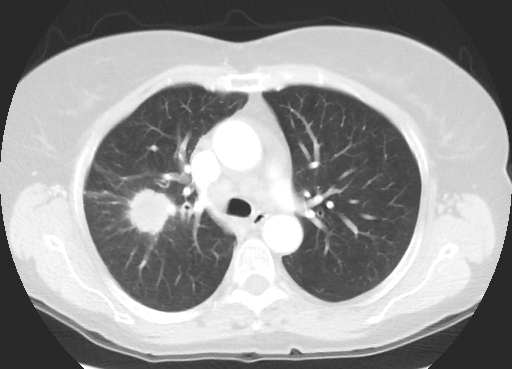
CT of the lungs, whole-chest slice followed by magnified views.
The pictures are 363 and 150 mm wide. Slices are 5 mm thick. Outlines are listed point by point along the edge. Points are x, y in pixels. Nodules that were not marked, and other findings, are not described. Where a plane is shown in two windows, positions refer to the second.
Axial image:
Solid mass in the right upper lung, about 33 x 30 mm. Its edge follows (146, 190) (137, 194) (130, 202) (132, 208) (130, 211) (131, 220) (141, 230) (151, 230) (154, 233) (161, 227) (167, 215) (173, 214) (175, 207) (163, 194) (155, 194) (150, 190).
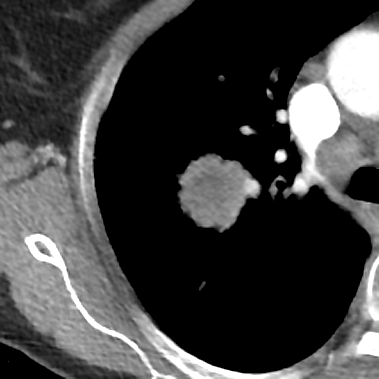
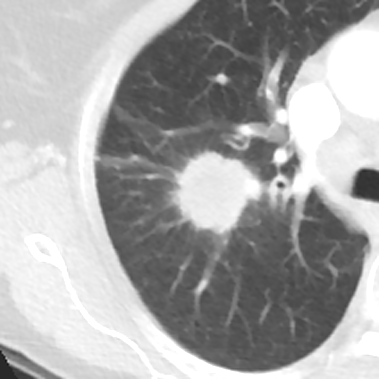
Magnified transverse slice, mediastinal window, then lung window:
The mass measures about 33 x 30 mm here. On the soft-tissue window it remains visible, about 40 HU. Its outline runs through (208, 154) (192, 161) (179, 176) (182, 186) (179, 197) (181, 208) (199, 226) (216, 226) (222, 231) (235, 220) (246, 199) (257, 196) (260, 185) (238, 161).
Summary: Solid mass in the upper zone of the right lung, up to 33 mm on these images.